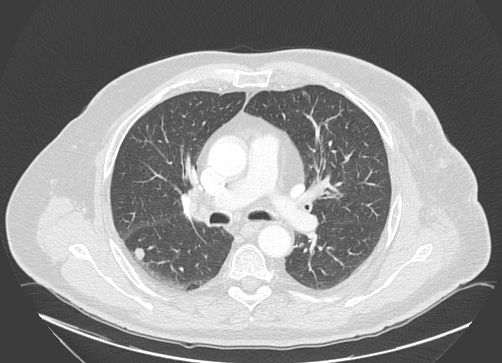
CT of the lungs, axial image at the level of the middle lung zones, lung window settings.
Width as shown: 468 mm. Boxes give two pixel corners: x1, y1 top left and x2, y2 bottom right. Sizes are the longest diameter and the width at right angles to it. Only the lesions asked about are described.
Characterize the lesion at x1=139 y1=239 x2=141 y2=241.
Nodule in the right mid zone, posterior, about 3 mm.
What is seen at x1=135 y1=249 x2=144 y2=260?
Solid nodule in the mid zone of the right lung, posteriorly, about 11 by 9 mm.
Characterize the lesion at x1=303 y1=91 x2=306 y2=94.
Nodule in the mid zone of the left lung, anteriorly, about 4 mm.